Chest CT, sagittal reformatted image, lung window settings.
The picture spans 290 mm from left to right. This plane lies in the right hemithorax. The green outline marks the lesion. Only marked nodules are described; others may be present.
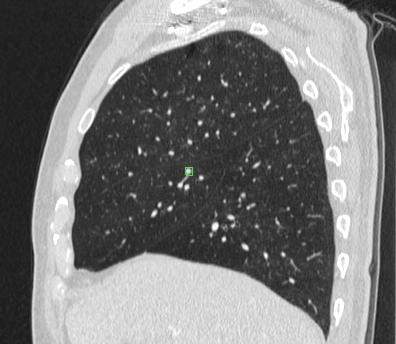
{"findings": "This plane shows a lung nodule of about 0.6 x 0.5 cm in the mid zone of the right lung.", "impression": "Lung nodule in the right mid lung, 0.6 cm."}